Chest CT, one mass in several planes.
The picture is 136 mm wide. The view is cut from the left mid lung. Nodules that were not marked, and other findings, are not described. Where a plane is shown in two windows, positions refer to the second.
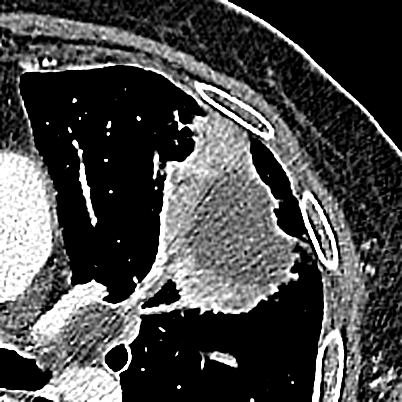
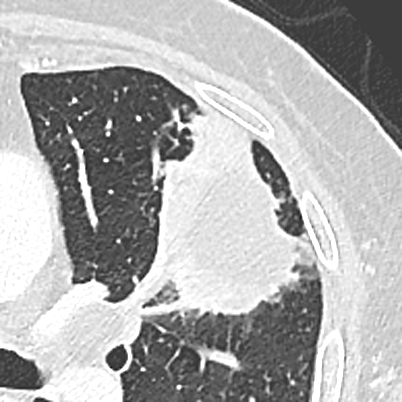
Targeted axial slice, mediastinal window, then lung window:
A solid mass is seen in the left mid zone; it measures about 74 x 52 mm on this slice. It is of soft-tissue attenuation, about 60 HU.
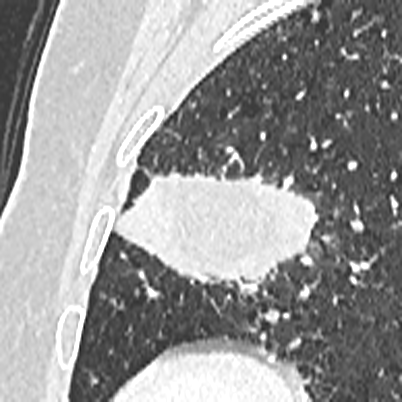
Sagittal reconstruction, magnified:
A solid mass is seen in the left mid lung; it measures about 71 x 41 mm on this plane.
Summary: Solid mass in the left mid lung. It measures 74 x 52 mm on its widest slice and 40 mm from top to bottom, volume about 63 mL.